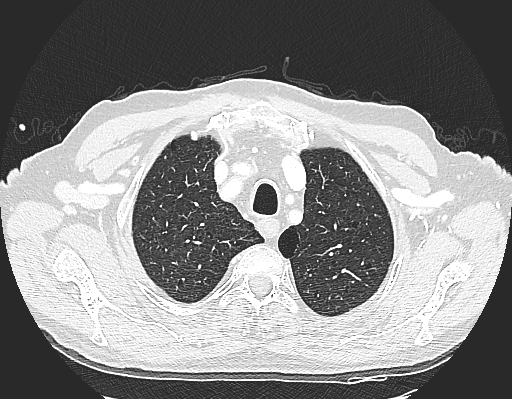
Chest CT, contrast-enhanced, series of five axial images, cranial to caudal, lung window settings.
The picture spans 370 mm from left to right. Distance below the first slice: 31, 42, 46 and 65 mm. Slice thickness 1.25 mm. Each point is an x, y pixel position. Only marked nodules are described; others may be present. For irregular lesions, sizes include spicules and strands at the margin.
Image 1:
No nodule is marked on this slice.
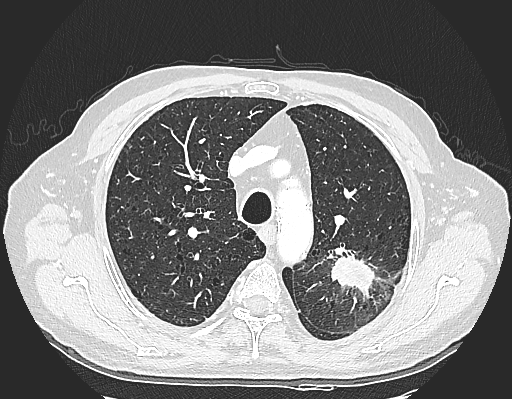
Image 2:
This slice shows a solid mass of about 3.6 x 2.9 cm in the left upper zone. Location on the image: (349, 272).
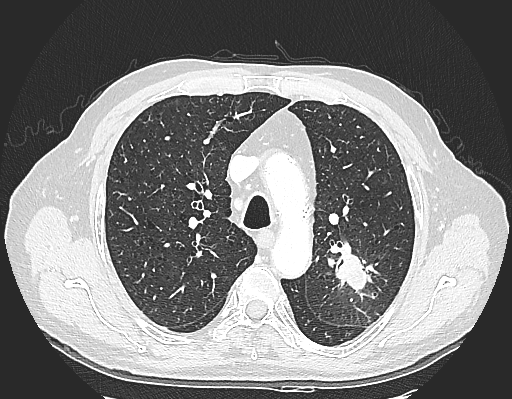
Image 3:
A solid mass is seen in the left upper zone; it measures about 3.0 x 2.4 cm on this slice. It lies at (351, 272).
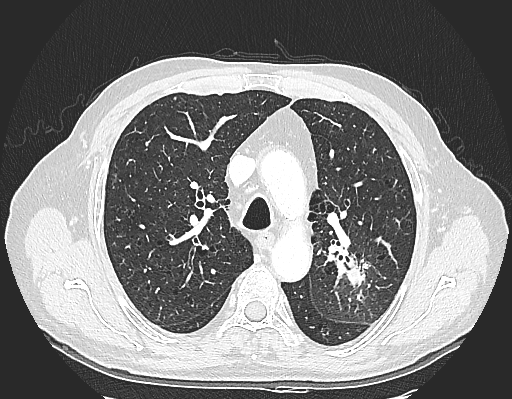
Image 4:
A solid mass is seen in the left upper lung; it measures about 2.2 x 1.8 cm on this slice. It is larger on the slices above. Location on the image: (356, 278).
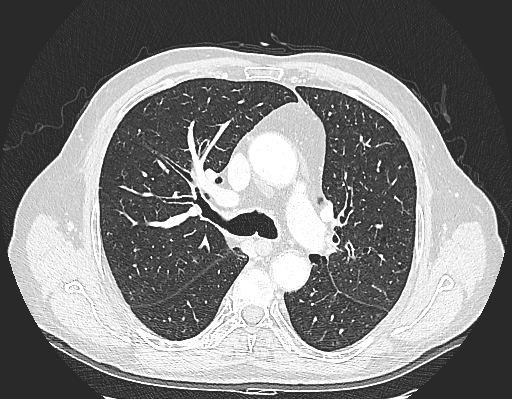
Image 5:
No marked nodule on this slice.
Summary: Solid mass in the upper zone of the left lung. It has a volume of about 12 mL and a craniocaudal extent of 30 mm.